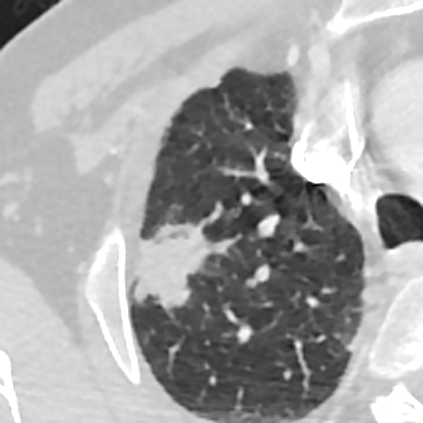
Chest CT, axial slice, magnified, lung window.
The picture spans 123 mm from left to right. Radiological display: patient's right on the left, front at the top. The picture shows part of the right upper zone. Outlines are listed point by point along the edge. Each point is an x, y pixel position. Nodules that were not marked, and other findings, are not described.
There is a solid pulmonary nodule in the upper zone of the right lung, measuring about 30 x 22 mm. Its outline runs through 199,225 165,225 149,240 142,239 132,277 132,296 137,304 144,305 151,297 164,310 179,310 194,292 190,275 200,272 216,250.